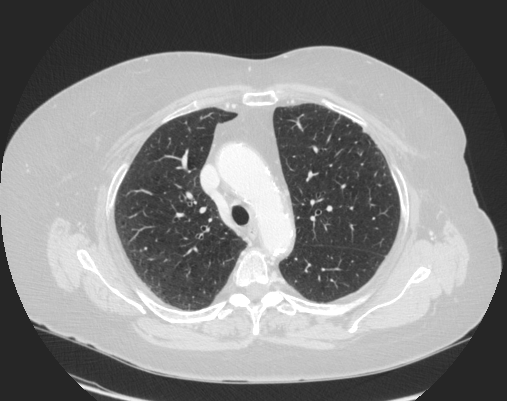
CT of the chest, series of five axial images, cranial to caudal, lung window.
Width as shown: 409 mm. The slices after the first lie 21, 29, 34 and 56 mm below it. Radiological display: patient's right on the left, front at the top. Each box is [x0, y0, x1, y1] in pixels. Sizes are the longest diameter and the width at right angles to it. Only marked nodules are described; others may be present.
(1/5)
No nodule is marked on this slice.
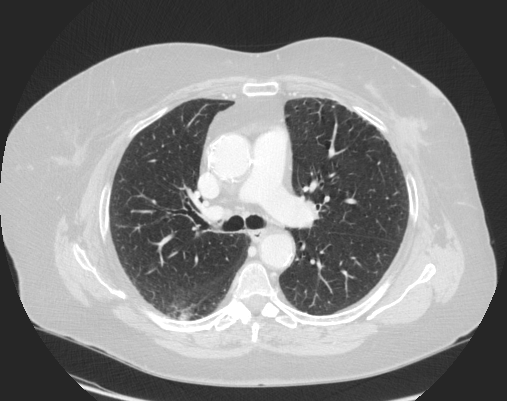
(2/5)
This slice shows a nodule of about 12 x 7 mm in the right lung, posterior. Its bounding box is [178, 312, 192, 319].
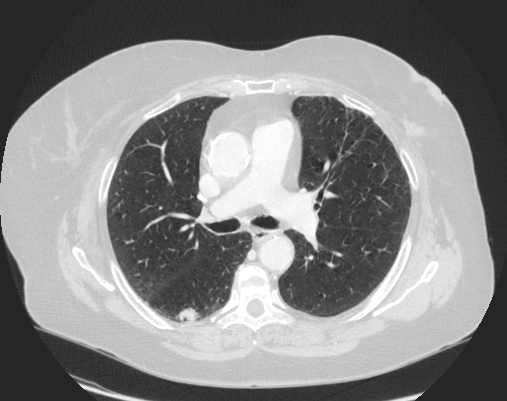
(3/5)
The nodule measures about 20 x 11 mm here. It lies within [176, 308, 200, 321].
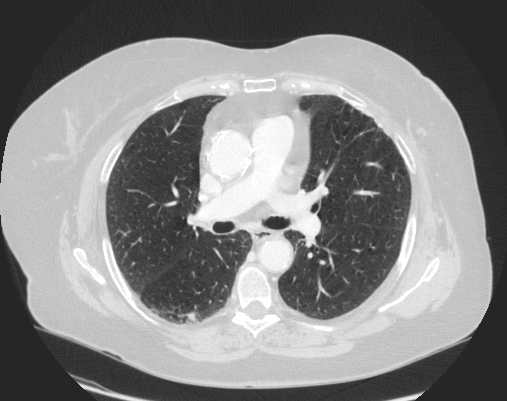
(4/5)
The nodule measures about 8 mm here. It lies within [187, 311, 195, 321].
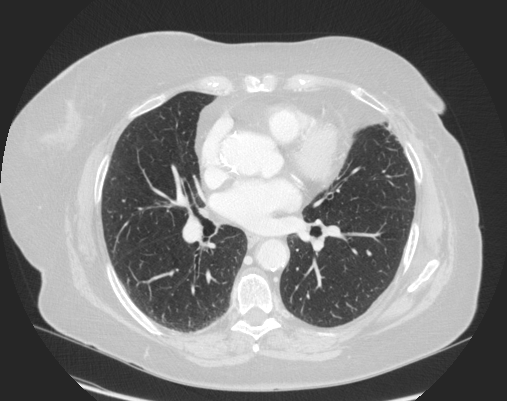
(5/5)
No nodule is recorded at this level.
Summary: Nodule in the right lung, up to 20 mm on these images.